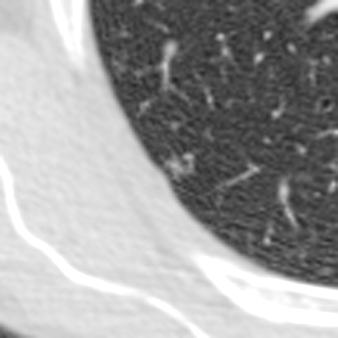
CT of the chest, enlarged transverse slice, lung window (level -500, width 1500 HU).
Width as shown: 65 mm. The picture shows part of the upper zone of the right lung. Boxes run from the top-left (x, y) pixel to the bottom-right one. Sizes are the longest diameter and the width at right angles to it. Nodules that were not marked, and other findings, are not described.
This slice shows a lung nodule of about 0.5 x 0.4 cm in the right upper lung, against the costal pleura. Location on the image: (168, 156) to (191, 182).